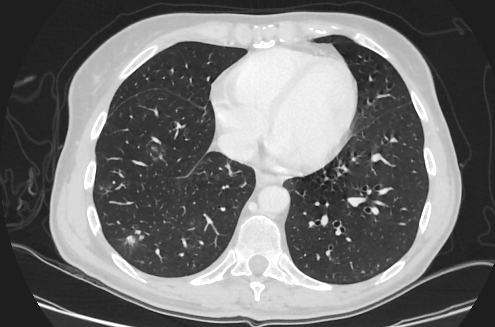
CT of the lungs, contrast-enhanced, whole-chest slice followed by magnified views.
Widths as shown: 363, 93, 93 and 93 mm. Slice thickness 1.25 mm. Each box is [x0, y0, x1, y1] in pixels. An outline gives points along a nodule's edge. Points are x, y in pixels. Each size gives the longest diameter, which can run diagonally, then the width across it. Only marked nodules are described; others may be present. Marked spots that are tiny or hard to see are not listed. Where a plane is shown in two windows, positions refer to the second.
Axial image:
At least two nodules are seen on this slice. (1) 0.7 x 0.6 cm solid nodule in the right lower lobe, posteriorly, peripheral, within [128, 237, 136, 246]. (2) Solid nodule, 0.4 x 0.4 cm, in the right lower lobe, posteriorly, close to the pleura, at (141, 238).
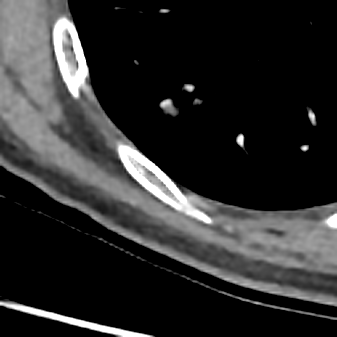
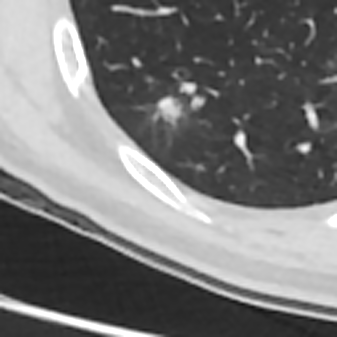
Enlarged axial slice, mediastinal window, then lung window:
There are two pulmonary nodules on this slice. (1) Solid nodule, 0.7 x 0.6 cm, peripheral, outline 165,101 162,117 170,126 176,126 185,111 182,102. (2) Solid nodule, 0.4 x 0.4 cm, peripheral, outline 191,99 194,110 200,110 206,104 202,98.
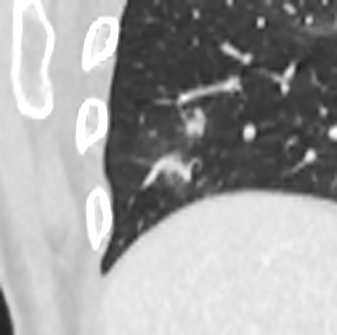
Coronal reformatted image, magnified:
Two nodules are seen on this plane. (1) Solid nodule, 0.8 x 0.7 cm, outline 165,158 161,163 168,184 175,185 180,173 189,168 179,158. (2) Solid nodule, 0.4 x 0.4 cm, within [189, 118, 202, 130].
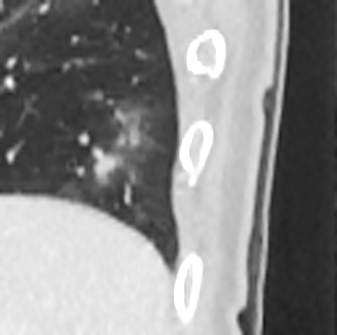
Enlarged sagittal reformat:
There are two pulmonary nodules on this plane. (1) Solid nodule, 0.8 x 0.5 cm, within [96, 158, 117, 185]. (2) Solid nodule, 0.5 x 0.4 cm, outline 131,131 128,143 131,148 136,148 142,138 139,132.
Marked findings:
Solid nodule in the right lower lobe. It measures 0.7 x 0.6 cm on its widest slice and 20 mm from top to bottom, volume about 530 mm³.